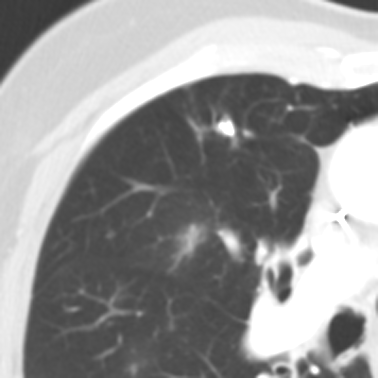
CT of the lungs, magnified axial slice, lung window (level -600, width 1500 HU).
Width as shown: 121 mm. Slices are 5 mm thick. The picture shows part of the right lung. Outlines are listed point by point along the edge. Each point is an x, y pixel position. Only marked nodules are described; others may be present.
On this image: This slice shows a nodule of about 1.4 x 1.0 cm in the right lung. Its edge follows (204, 225) (185, 223) (174, 232) (174, 257) (177, 260) (200, 248) (207, 236).